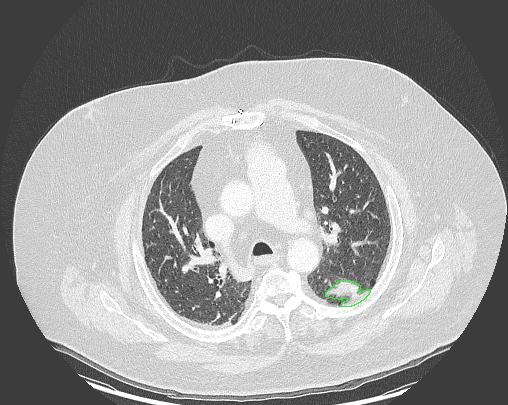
CT of the lungs, axial slice, lung window (level -600, width 1600 HU).
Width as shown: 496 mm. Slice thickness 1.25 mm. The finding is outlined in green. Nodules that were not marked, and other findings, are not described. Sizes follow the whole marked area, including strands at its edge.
FINDINGS: An irregularly shaped solid mass is seen in the left lung, posterior; it measures about 43 x 25 mm on this slice. It is dense throughout, with no ground-glass part.
Impression: Left lung: solid mass, 43 mm.